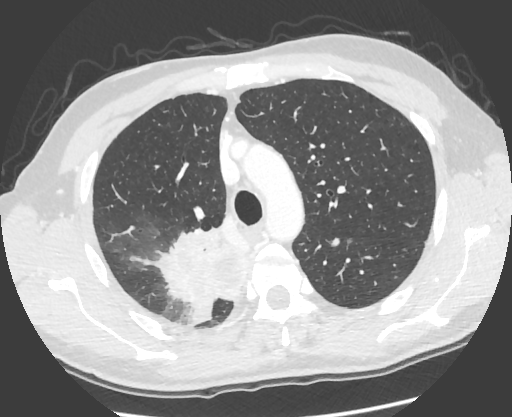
Chest CT, axial slice through the upper lungs, lung window settings.
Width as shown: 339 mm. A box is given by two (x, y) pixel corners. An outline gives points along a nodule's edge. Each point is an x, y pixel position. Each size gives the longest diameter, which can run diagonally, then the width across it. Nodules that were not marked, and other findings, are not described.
On this image: This slice shows two pulmonary lesions. (1) 68 by 61 mm solid mass in the upper zone of the right lung, posterior, outline (219, 227) (182, 234) (168, 253) (162, 253) (153, 262) (164, 274) (170, 295) (186, 303) (190, 325) (208, 321) (216, 302) (237, 299) (244, 279) (245, 255) (227, 243). (2) Nodule, 7 mm, in the left upper zone, surrounded by aerated lung, within (331, 238)-(340, 247).
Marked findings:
Two pulmonary lesions, one in each lung, the largest 68 mm on this slice.